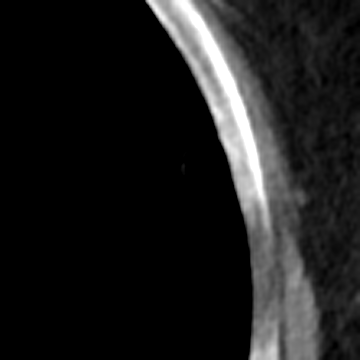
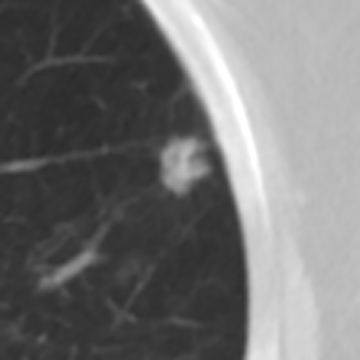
CT of the chest, magnified axial slice, mediastinal window, then lung window.
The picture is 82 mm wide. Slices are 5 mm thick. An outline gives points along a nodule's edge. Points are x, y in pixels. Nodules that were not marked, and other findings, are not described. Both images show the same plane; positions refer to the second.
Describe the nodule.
A nodule is seen in the lung, subpleural; it measures about 14 x 12 mm on this slice.
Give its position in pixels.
Its outline runs through (181, 137) (170, 143) (160, 173) (164, 185) (177, 198) (186, 199) (211, 178) (212, 169) (204, 147) (198, 141).